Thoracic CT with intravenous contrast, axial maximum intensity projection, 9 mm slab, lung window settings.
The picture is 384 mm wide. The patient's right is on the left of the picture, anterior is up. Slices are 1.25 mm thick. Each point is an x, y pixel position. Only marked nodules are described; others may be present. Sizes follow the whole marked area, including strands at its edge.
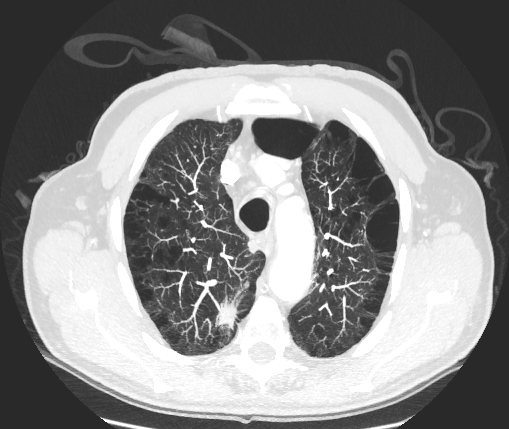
{"findings": "This projection shows at least three nodules. (1) Irregular nodule or cluster of touching nodules, 2.5 x 1.6 cm, in the right upper zone, posteriorly, at (228, 313). (2) 0.6 x 0.4 cm lung nodule, at (247, 284). (3) Solid lung nodule, 1.1 x 0.9 cm, at (253, 246).", "impression": "Multiple pulmonary nodules, up to 2.5 cm here."}